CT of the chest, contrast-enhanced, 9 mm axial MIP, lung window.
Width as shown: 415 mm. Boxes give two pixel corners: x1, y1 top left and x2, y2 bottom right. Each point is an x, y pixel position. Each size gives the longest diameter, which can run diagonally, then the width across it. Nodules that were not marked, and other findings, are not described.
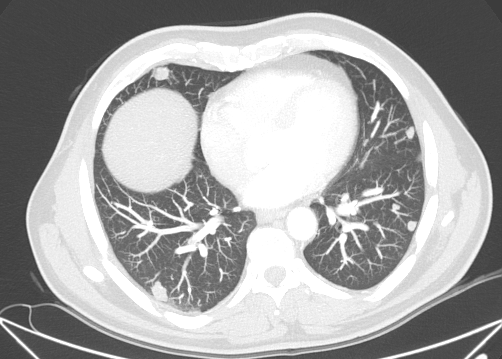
This projection shows six pulmonary nodules. (1) Nodule, 3 mm, in the lower zone of the right lung, at (111, 203). (2) 21 x 14 mm solid nodule in the lower zone of the right lung, posterior, within x1=150 y1=280 x2=169 y2=303. (3) 14 x 13 mm solid nodule in the lower zone of the right lung, anterior, within x1=154 y1=67 x2=169 y2=80. (4) Nodule, 7 mm, in the lower zone of the left lung, within x1=393 y1=204 x2=400 y2=210. (5) Nodule, 11 x 8 mm, in the left lower zone, within x1=406 y1=126 x2=415 y2=139. (6) Nodule, 11 x 9 mm, in the left lower zone, posterior, within x1=407 y1=220 x2=417 y2=231.